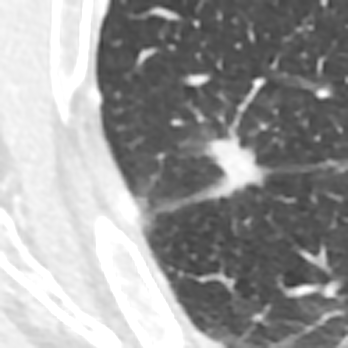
Thoracic CT, series of five magnified axial images, cranial to caudal, lung window (level -550, width 1400 HU).
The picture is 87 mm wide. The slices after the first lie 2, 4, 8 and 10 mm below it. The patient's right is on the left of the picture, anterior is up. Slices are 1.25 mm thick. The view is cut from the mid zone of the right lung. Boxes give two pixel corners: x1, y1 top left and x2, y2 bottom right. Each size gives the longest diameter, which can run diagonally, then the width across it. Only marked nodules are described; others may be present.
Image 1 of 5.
Solid lung nodule in the right mid lung, about 14 x 12 mm. Position: x1=212 y1=139 x2=255 y2=191.
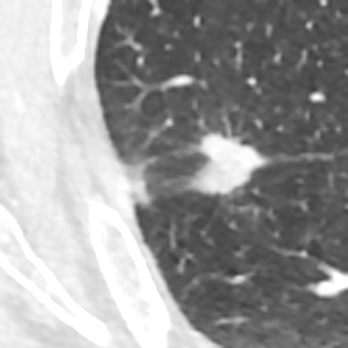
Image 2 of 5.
Solid lung nodule in the right mid lung, about 16 x 15 mm. Position: x1=203 y1=136 x2=261 y2=191.
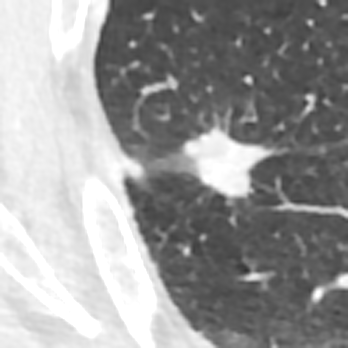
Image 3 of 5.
Solid lung nodule in the right mid lung, about 19 x 16 mm. It is dense throughout, with no ground-glass part. Its bounding box is x1=187 y1=131 x2=263 y2=194.
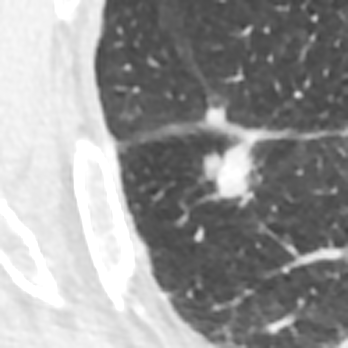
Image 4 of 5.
A solid lung nodule is seen in the right mid lung; it measures about 14 x 11 mm on this slice. Location on the image: x1=209 y1=145 x2=250 y2=194.
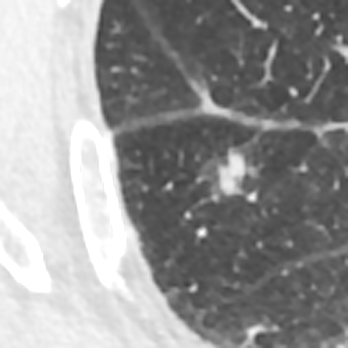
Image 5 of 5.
A solid lung nodule is seen in the mid zone of the right lung; it measures about 9 x 5 mm on this slice. Its bounding box is x1=223 y1=156 x2=241 y2=190.
Summary: Solid lung nodule in the mid zone of the right lung, up to 19 mm on these images.